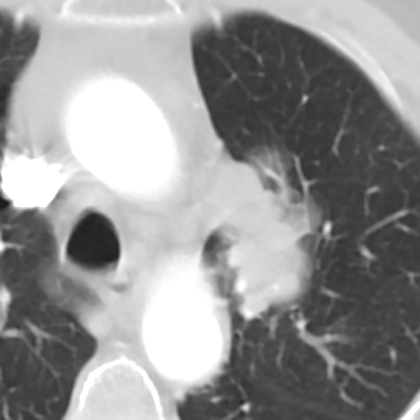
CT of the lungs, magnified transverse slice, lung window settings.
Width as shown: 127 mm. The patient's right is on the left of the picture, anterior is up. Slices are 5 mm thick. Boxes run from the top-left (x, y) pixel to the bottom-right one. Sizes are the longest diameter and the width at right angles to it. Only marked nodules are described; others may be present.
This slice shows a solid mass of about 51 x 34 mm in the lung, abutting the mediastinal or hilar structures. Position: (206, 156) to (319, 323).